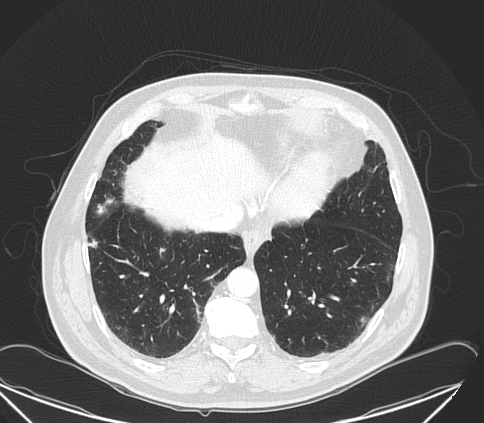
Chest CT, contrast-enhanced, an overview slice, then enlarged views.
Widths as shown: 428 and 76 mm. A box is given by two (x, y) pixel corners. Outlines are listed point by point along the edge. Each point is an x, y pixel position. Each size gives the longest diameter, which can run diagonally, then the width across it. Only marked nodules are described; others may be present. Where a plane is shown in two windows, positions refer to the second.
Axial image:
This slice shows at least four nodules. (1) 0.8 x 0.8 cm pulmonary nodule in the lower zone of the right lung, against the costal pleura, within (88, 239)-(97, 248). (2) Irregular nodule or cluster of touching nodules, 0.8 x 0.6 cm, in the right lower zone, close to the pleura, outline (114, 200) (111, 198) (107, 198) (106, 202) (103, 205) (99, 205) (98, 213) (101, 213) (103, 211) (103, 205) (105, 203) (111, 204) (113, 203). (3) 0.5 x 0.4 cm pulmonary nodule in the right lower zone, surrounded by aerated lung, at (161, 249). (4) 0.6 x 0.4 cm pulmonary nodule in the left lower lung, posteriorly, at (364, 319).
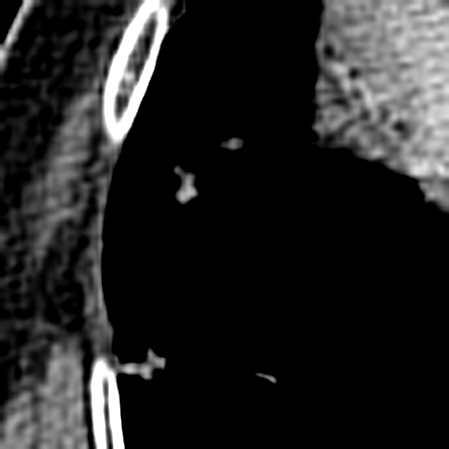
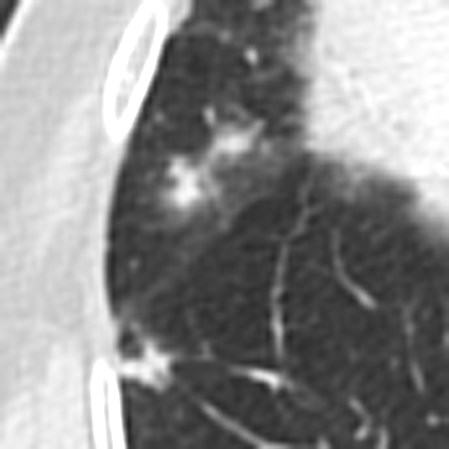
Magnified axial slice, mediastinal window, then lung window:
This slice shows three pulmonary nodules. (1) 0.8 x 0.8 cm pulmonary nodule in the right lung, against the costal pleura, outline (153, 341) (134, 359) (122, 361) (120, 371) (159, 390) (171, 378) (171, 358). (2) Pulmonary nodule, 0.9 x 0.6 cm, in the lower zone of the right lung, peripheral, outline (202, 162) (178, 164) (172, 177) (174, 207) (191, 207) (201, 197). (3) Pulmonary nodule, 0.8 x 0.6 cm, in the lower zone of the right lung, close to the pleura, outline (220, 127) (211, 155) (240, 161) (254, 154) (260, 139) (239, 125).
Summary: These slices show multiple nodules in both lungs.